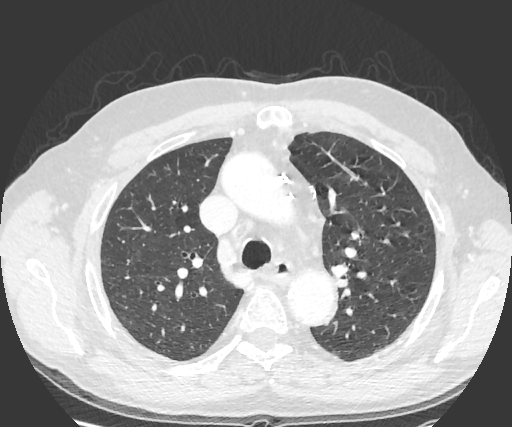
Thoracic CT with intravenous contrast, series of seven axial images, cranial to caudal, lung window settings.
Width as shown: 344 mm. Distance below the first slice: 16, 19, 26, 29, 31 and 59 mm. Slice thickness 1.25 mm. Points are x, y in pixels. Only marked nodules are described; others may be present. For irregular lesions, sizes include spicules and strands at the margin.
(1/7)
No nodule is recorded at this level.
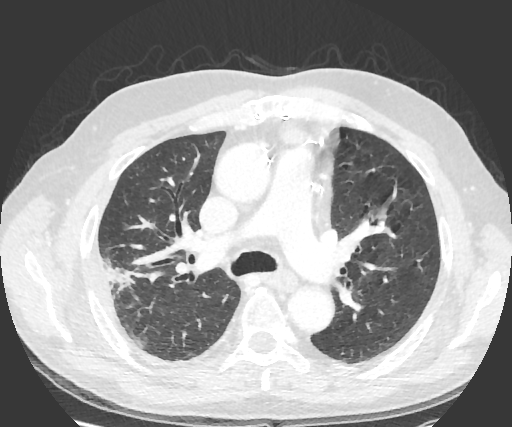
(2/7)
There is a solid mass in the right lung, measuring about 28 by 19 mm. It lies at (118, 275).
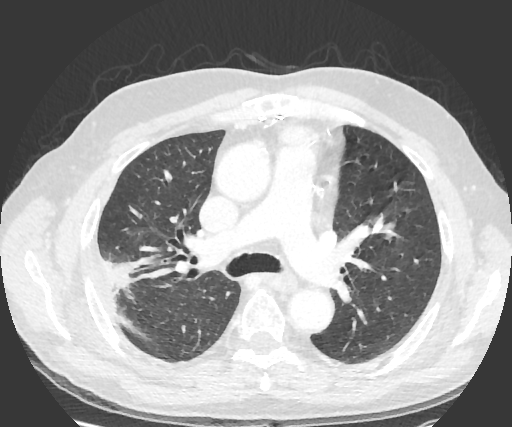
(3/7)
It measures about 32 by 26 mm on this slice. Location on the image: (117, 275).
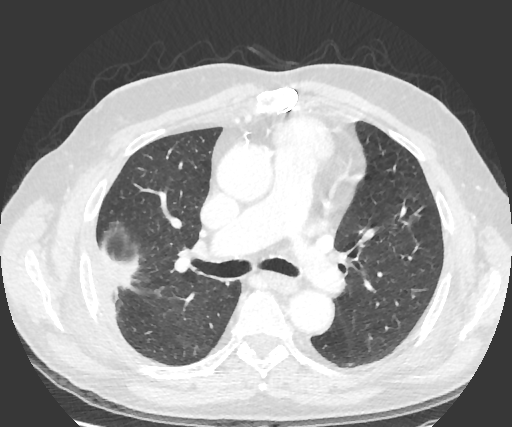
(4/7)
It measures about 51 by 26 mm on this slice. Position: (117, 273).
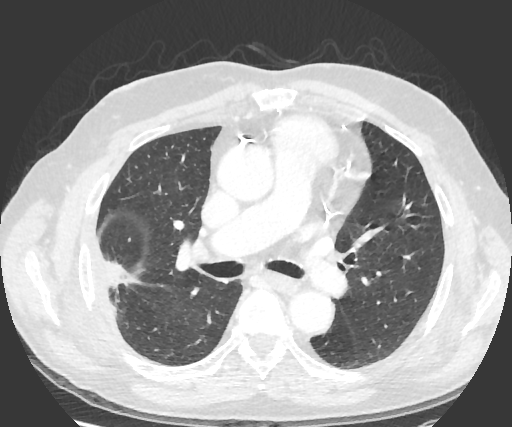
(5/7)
It measures about 30 by 26 mm on this slice. Position: (115, 275).
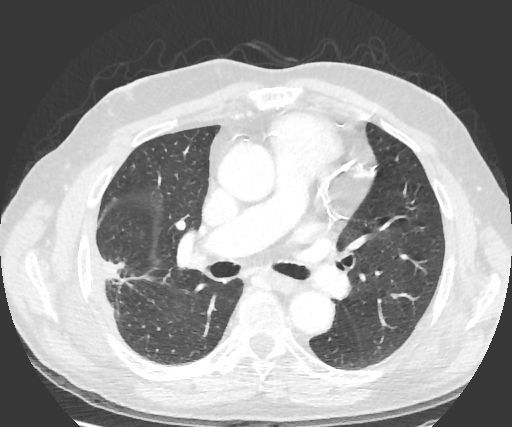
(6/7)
The mass measures about 21 by 19 mm here. Position: (111, 271).
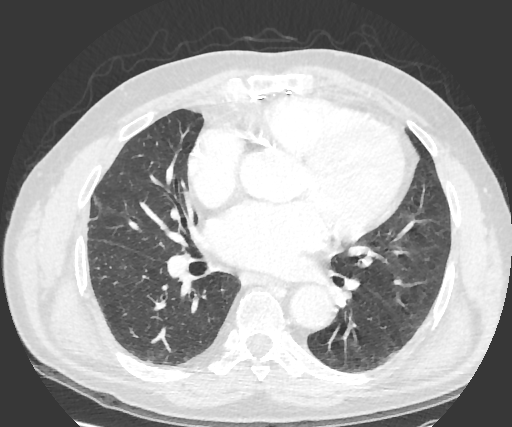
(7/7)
No nodule is marked on this slice.
Conclusion: Solid mass in the right lung, up to 51 mm on these images.